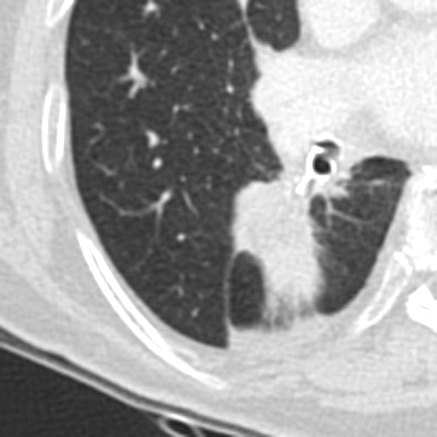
CT of the chest, magnified axial slice, lung window.
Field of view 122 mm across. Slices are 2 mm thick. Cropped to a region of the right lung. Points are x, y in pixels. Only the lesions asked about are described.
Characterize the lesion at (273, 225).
Solid mass in the right lung, about 36 x 23 mm. It is of uniform soft-tissue density and hides the vessels within it.